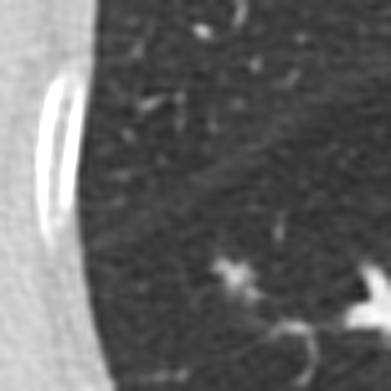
CT of the chest, targeted transverse slice, lung window settings.
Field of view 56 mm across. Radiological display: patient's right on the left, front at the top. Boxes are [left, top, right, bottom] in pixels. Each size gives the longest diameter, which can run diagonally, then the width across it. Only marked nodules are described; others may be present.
Nodule in the lung, about 5 mm. It is larger on the slices above. Its bounding box is [221, 262, 246, 292].